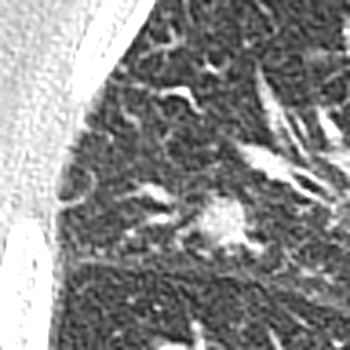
Thoracic CT, enlarged transverse slice, lung window (level -550, width 1400 HU).
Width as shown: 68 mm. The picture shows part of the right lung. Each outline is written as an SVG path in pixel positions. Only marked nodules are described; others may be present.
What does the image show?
This slice shows a solid nodule of about 0.9 x 0.8 cm in the right lung.
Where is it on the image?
Its edge follows M243 202L226 208L212 205L205 228L224 236L242 232Z.